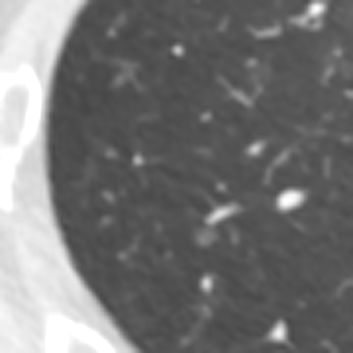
Thoracic CT, axial slice, magnified, lung window.
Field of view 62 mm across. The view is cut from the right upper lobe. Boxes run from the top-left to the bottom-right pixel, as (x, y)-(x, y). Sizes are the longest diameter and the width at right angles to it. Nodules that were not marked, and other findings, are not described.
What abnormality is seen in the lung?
This slice shows a pulmonary nodule of about 4 mm in the right upper lobe.
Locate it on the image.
Location on the image: (196, 231)-(217, 250).